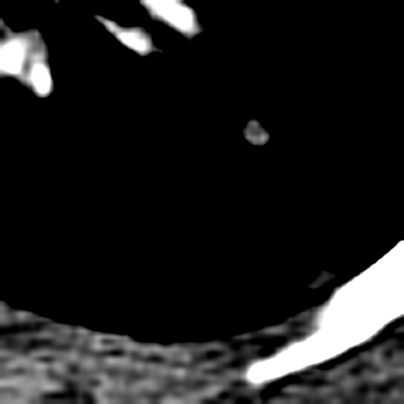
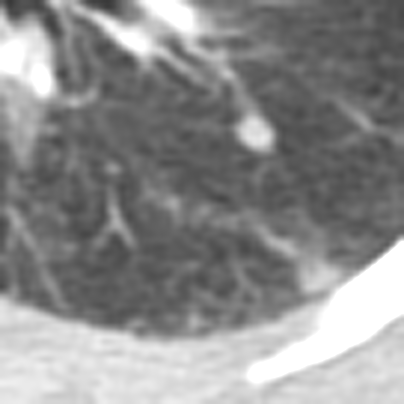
Thoracic CT, targeted axial slice, mediastinal window, then lung window.
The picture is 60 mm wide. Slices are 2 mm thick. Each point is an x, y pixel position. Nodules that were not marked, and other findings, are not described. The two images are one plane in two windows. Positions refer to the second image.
Findings: A solid nodule is seen in the lung, away from the chest wall; it measures about 6 mm on this slice. Position: (259, 136).
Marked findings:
Solid nodule in the lung, 6 mm in average diameter.